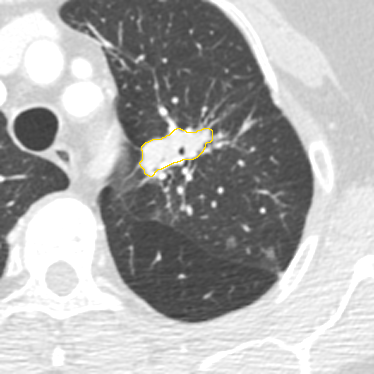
CT of the chest, axial image, magnified, lung window.
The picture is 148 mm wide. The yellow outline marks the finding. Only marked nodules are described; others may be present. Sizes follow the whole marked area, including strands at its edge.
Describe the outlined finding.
A solid mass is seen in the lung; it measures about 30 by 12 mm on this slice.